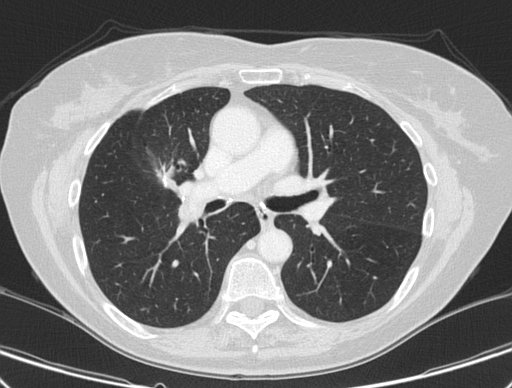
CT of the lungs, axial image, lung window.
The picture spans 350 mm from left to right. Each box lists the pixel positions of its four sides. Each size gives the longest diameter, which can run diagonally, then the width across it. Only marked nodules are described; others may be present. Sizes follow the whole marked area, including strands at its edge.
Solid pulmonary nodule in the mid zone of the right lung, about 22 by 14 mm. Its bounding box is left=157, top=166, right=178, bottom=194.